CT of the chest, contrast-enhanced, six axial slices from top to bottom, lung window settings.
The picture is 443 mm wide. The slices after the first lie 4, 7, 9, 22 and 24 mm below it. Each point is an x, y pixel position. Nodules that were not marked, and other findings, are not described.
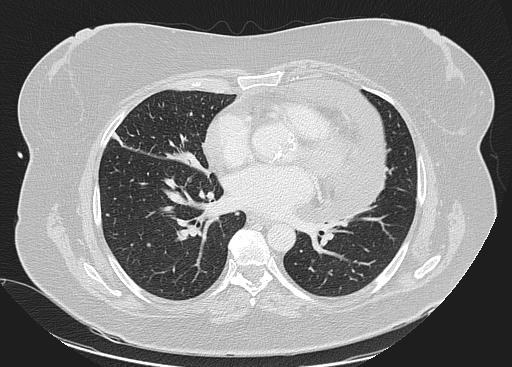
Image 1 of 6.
Two nodules are seen on this slice. (1) Nodule, 0.5 x 0.4 cm, in the right lung, at (237, 214). (2) Nodule, 0.5 x 0.5 cm, in the left lung, posterior, surrounded by aerated lung, at (313, 261).
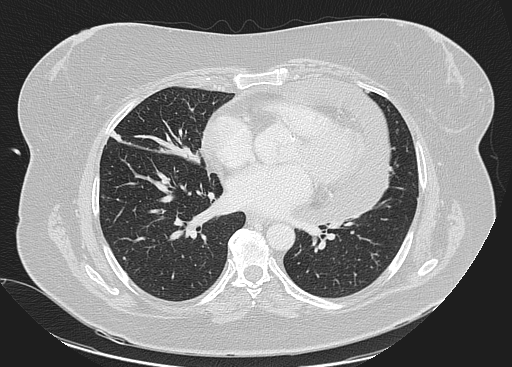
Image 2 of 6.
This slice shows a nodule of about 0.3 x 0.3 cm in the right lower lung. Location on the image: (153, 240).
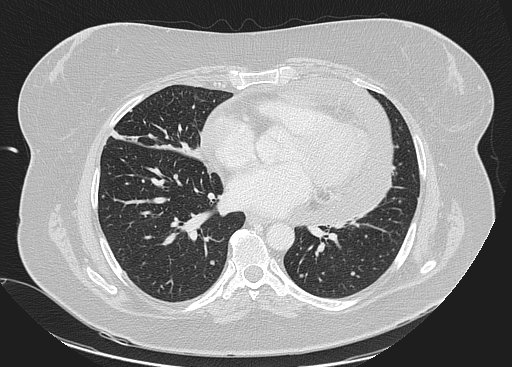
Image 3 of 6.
This slice shows three pulmonary nodules. (1) 0.6 x 0.4 cm nodule in the right lower lung, posterior, at (212, 262). (2) 0.6 x 0.4 cm nodule in the left lower lung, posteriorly, at (301, 276). (3) 0.6 x 0.5 cm nodule in the left lower lung, posterior, at (352, 273).
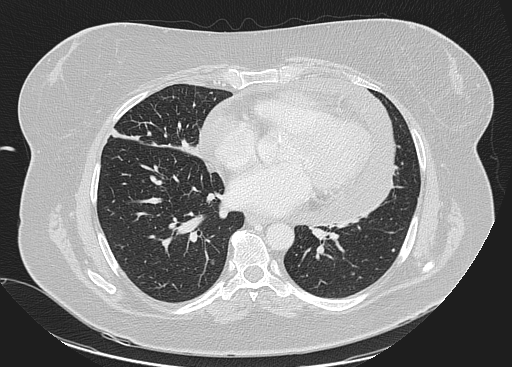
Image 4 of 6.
This slice shows three pulmonary nodules. (1) Nodule, 0.6 x 0.4 cm, in the right lower zone, posteriorly, at (212, 261). (2) 0.6 x 0.3 cm nodule in the left lower zone, posterior, at (353, 273). (3) Nodule, 0.4 x 0.4 cm, in the left lower zone, posteriorly, close to the pleura, at (393, 250).
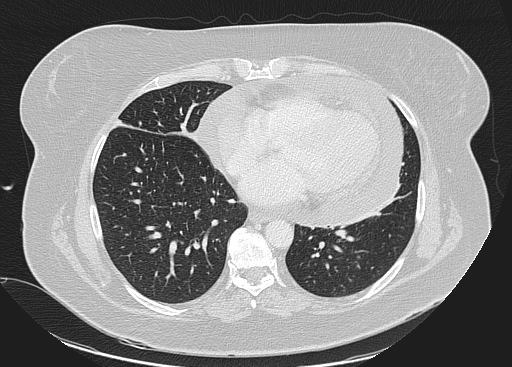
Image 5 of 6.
A nodule is seen in the lower zone of the left lung, posteriorly; it measures about 0.3 x 0.2 cm on this slice. This slice passes near its upper edge. It lies at (359, 257).
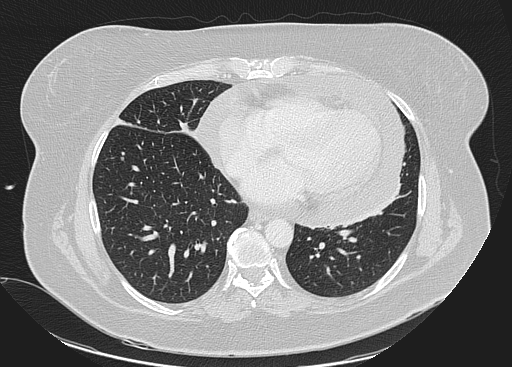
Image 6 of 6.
Nodule in the left lower lung, posteriorly, surrounded by aerated lung, about 0.5 x 0.4 cm. Position: (358, 257).
IMPRESSION: Multiple pulmonary nodules in both lungs.